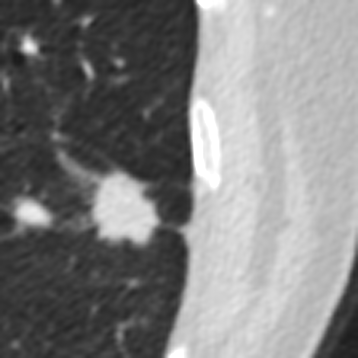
CT of the chest, magnified transverse slice, lung window settings.
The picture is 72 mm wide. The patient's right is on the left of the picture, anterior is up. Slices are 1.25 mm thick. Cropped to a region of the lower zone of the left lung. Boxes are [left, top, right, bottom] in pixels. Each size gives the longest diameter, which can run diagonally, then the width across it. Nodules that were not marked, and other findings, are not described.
Findings: A solid pulmonary nodule is seen in the left lower zone; it measures about 1.4 x 1.0 cm on this slice. Its bounding box is [102, 179, 154, 242].